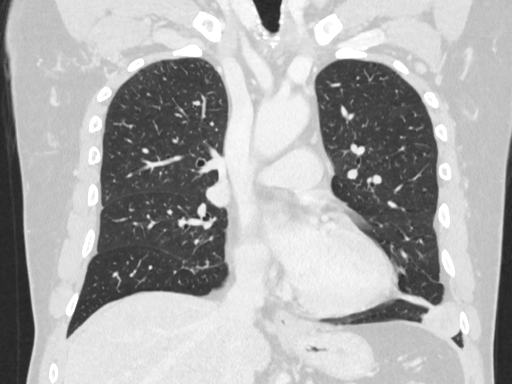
CT of the lungs, contrast-enhanced, coronal reformat, lung window.
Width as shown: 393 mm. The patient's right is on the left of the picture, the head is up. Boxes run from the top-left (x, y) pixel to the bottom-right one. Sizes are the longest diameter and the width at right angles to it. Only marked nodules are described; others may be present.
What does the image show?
A solid mass is seen in the left basal zone; it measures about 32 x 25 mm on this plane.
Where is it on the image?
Position: (422, 305) to (459, 336).